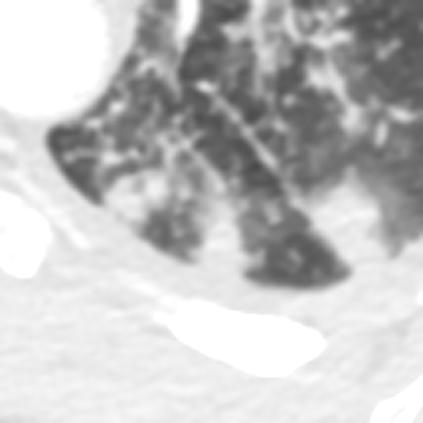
CT of the lungs, targeted axial slice, lung window (level -550, width 1400 HU).
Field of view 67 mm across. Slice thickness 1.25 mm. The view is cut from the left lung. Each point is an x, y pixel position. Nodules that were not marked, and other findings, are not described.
At least three nodules are seen on this slice. (1) Lesion, 10 by 8 mm, in the left lung, at (134, 201). (2) 13 by 12 mm irregular nodule or cluster of touching nodules in the left lung, at (220, 249). (3) 17 by 12 mm lesion in the left lung, at (348, 219).